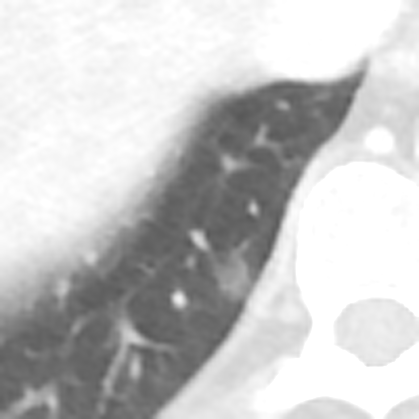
Chest CT, axial image, magnified, lung window.
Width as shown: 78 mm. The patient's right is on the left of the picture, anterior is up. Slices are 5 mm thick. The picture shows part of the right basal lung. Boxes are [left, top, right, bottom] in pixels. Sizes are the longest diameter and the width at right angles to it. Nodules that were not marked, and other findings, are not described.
On this image: This slice shows a solid pulmonary nodule of about 1.0 x 0.7 cm in the basal zone of the right lung. It lies within [215, 252, 250, 303].